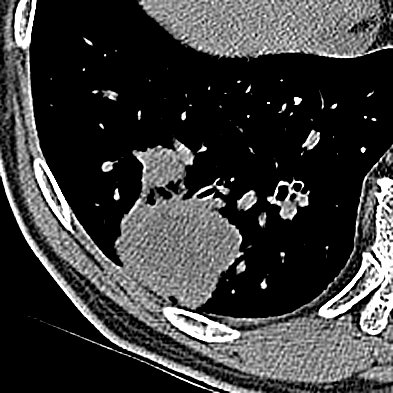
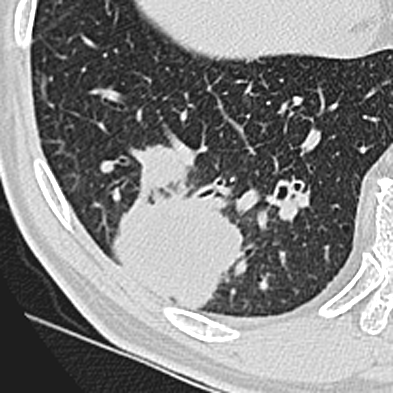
Thoracic CT, one lung mass in several planes.
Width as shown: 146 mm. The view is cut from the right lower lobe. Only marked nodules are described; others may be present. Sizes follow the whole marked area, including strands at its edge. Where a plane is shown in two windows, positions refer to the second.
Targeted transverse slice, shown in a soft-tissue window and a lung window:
Solid lung mass in the right lower lobe, against the costal pleura, about 66 x 48 mm. It is of soft-tissue attenuation, about 40 HU.
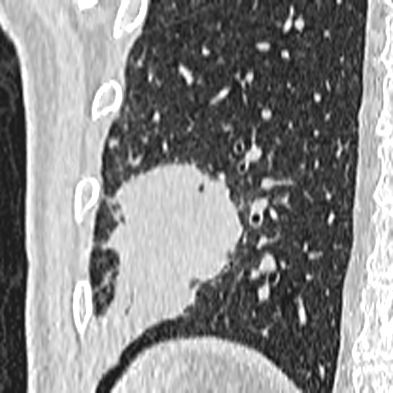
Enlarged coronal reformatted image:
This plane shows a solid lung mass of about 91 x 52 mm in the right lower lobe.
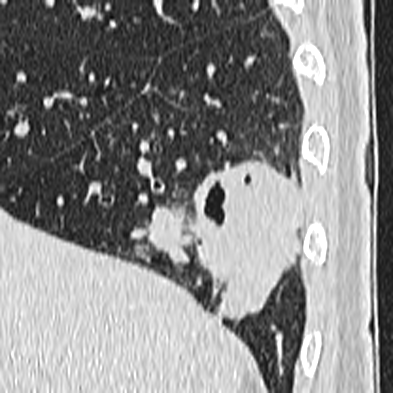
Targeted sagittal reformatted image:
An irregularly shaped solid lung mass is seen in the right lower lobe; it measures about 62 x 56 mm on this plane.
Conclusion: Solid lung mass in the right lower lobe, up to 91 mm on these images.